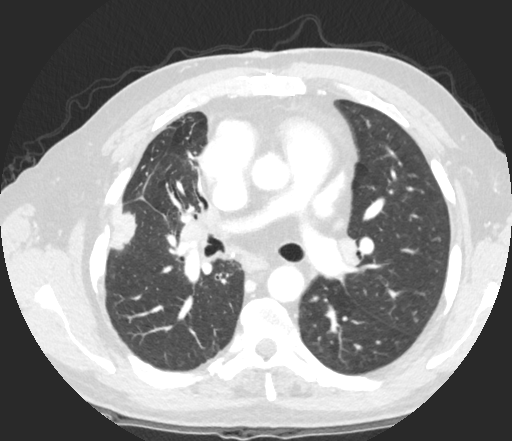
Thoracic CT with intravenous contrast, axial image at the level of the middle lung zones, lung window.
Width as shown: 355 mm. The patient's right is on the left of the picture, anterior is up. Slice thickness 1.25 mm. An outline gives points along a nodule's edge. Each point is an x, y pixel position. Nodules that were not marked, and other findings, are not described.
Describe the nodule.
A solid mass is seen in the right mid lung; it measures about 3.4 x 1.9 cm on this slice.
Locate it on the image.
Outline: 120,201 114,212 113,228 110,241 110,246 118,249 124,248 131,241 136,230 135,213 132,213 130,211 124,213 122,211 122,203.